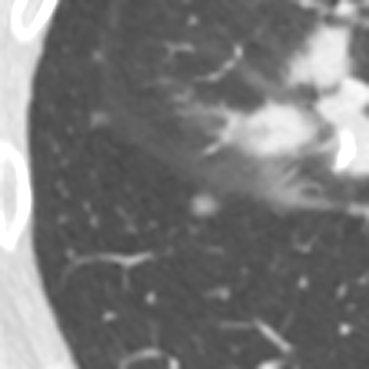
Thoracic CT, magnified axial slice, lung window.
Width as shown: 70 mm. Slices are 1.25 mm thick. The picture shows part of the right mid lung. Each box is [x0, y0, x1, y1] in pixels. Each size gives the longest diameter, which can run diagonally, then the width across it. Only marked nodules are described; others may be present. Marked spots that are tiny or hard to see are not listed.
This slice shows a nodule of about 6 by 4 mm in the right mid zone, away from the chest wall. Location on the image: [188, 192, 216, 216].